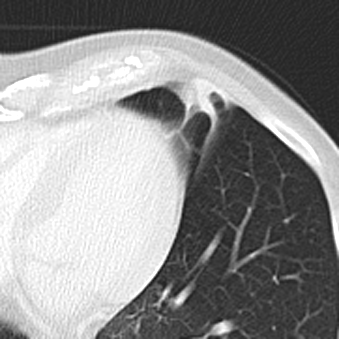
CT of the lungs, targeted axial image, lung window (level -500, width 1500 HU).
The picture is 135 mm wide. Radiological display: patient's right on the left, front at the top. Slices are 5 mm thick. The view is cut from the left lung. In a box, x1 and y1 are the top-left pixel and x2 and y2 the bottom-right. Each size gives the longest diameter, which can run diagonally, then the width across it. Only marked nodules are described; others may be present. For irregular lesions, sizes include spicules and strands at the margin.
FINDINGS: There is an irregular nodule or cluster of touching nodules in the left lung, in contact with the chest wall pleura, measuring about 2.3 x 1.9 cm. Position: x1=171 y1=86 x2=219 y2=130.